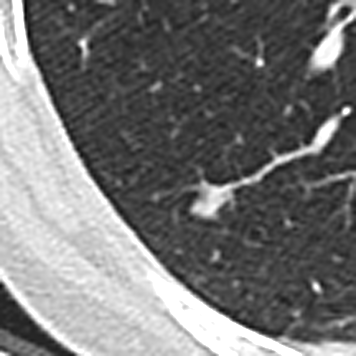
CT of the chest, axial slice, magnified, lung window settings.
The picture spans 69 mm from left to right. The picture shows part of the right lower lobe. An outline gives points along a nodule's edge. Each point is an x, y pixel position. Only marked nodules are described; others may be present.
Findings: This slice shows a solid lung nodule of about 8 by 5 mm in the right lower lobe. It is dense throughout, with no ground-glass part. Its edge follows 195,212 219,213 230,201 229,192 205,192.